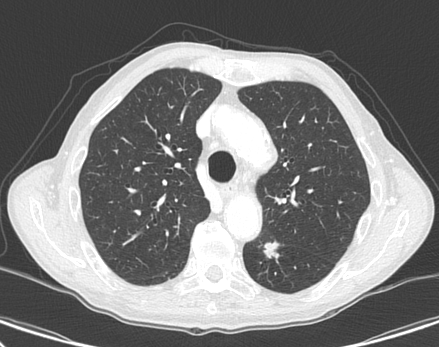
Thoracic CT, contrast-enhanced, axial image, lung window.
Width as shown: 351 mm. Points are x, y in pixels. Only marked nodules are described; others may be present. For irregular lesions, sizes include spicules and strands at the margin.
This slice shows an irregular nodule or cluster of touching nodules of about 1.6 x 1.6 cm in the left upper zone, posteriorly. Location on the image: (270, 252).